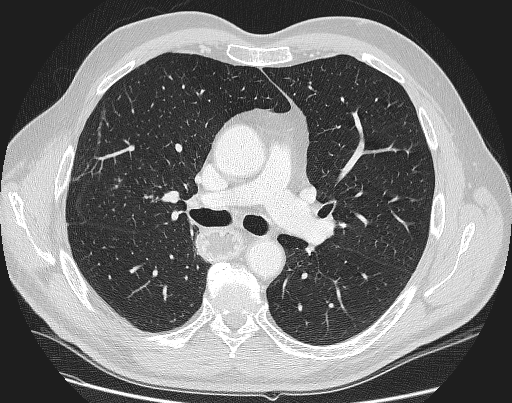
CT of the chest with intravenous contrast, axial image, lung window (level -450, width 1500 HU).
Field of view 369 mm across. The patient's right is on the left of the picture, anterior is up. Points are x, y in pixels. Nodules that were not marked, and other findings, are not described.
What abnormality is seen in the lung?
There is a nodule in the right lung, measuring about 5 x 3 mm in its largest part. It is cut in two separate parts on this slice. This slice passes near its lower edge.
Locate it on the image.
It lies at (119, 179).